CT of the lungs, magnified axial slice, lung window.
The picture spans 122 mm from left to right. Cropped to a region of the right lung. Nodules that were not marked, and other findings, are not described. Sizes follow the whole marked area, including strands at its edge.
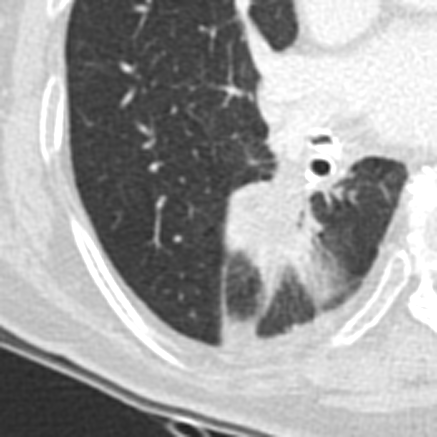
Findings: This slice shows a solid mass of about 33 x 27 mm in the right lung. It is dense throughout, with no ground-glass part.
IMPRESSION: 33 mm solid mass in the right lung.